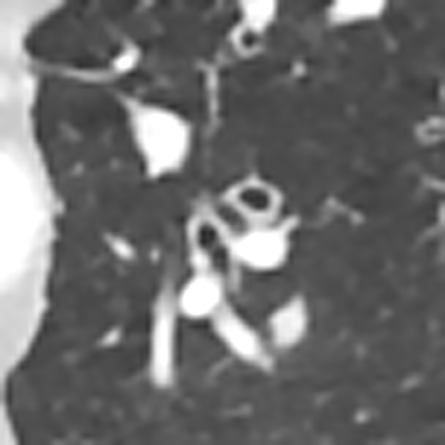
CT of the lungs, magnified axial slice, lung window (level -600, width 1500 HU).
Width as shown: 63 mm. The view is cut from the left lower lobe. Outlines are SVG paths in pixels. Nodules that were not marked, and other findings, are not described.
On this image: There is a solid pulmonary nodule in the left lower lobe, measuring about 0.9 x 0.6 cm. This slice passes near its lower edge. Its outline runs through M303 295L270 324L282 354L295 350L309 330Z.